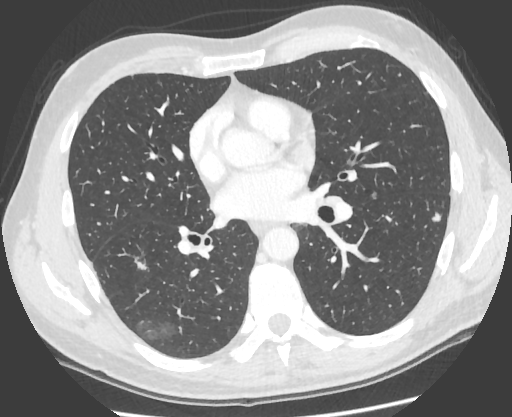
Thoracic CT, contrast-enhanced, transverse slice, lung window settings.
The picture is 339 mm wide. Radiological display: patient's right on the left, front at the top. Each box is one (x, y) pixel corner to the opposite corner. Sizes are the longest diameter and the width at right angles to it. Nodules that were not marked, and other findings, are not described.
FINDINGS: Nodule in the mid zone of the left lung, about 6 mm. It lies within (432, 212) to (441, 221).